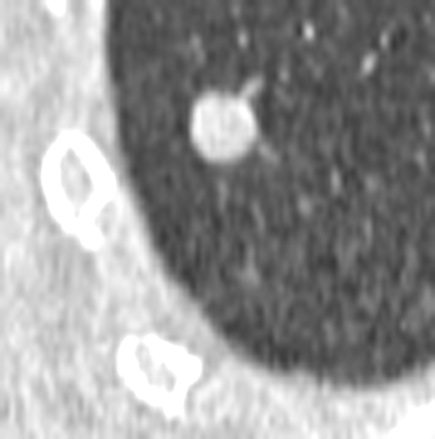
CT of the lungs, magnified coronal reformatted image, lung window (level -600, width 1600 HU).
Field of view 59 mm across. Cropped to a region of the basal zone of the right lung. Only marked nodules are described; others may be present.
- Findings: A rounded solid nodule is seen in the right basal zone; it measures about 12 by 11 mm on this plane.
- Appearance: It is dense throughout, with no ground-glass part.
- Impression: 12 mm solid nodule in the right basal zone.